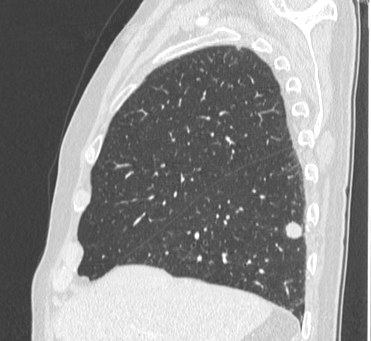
Chest CT, sagittal reformatted image, lung window settings.
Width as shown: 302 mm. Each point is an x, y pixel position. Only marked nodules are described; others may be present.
On this image: This plane shows a solid nodule of about 1.4 x 1.3 cm in the lower lobe, posterior. Position: (294, 230).
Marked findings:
Lower lobe: solid nodule, 1.4 cm.